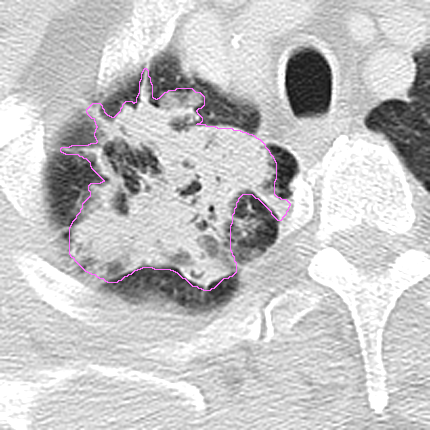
CT of the chest, enlarged transverse slice, lung window (level -450, width 1500 HU).
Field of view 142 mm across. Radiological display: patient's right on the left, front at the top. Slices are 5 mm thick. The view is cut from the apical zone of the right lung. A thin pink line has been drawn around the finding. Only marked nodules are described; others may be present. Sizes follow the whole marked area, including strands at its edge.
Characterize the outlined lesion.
There is a lobulated or irregular solid lung mass in the apical zone of the right lung, against the mediastinum or hilum, measuring about 77 x 70 mm.